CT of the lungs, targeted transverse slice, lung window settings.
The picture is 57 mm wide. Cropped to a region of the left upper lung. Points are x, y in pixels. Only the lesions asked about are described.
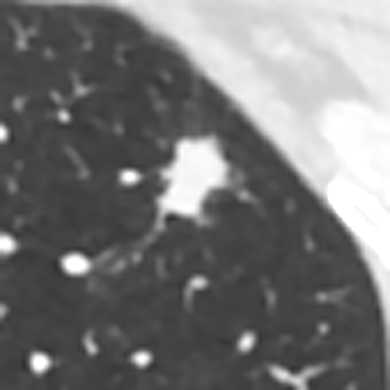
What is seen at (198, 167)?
Solid nodule in the left upper lung, subpleural, about 12 x 8 mm. It is of uniform soft-tissue density and hides the vessels within it.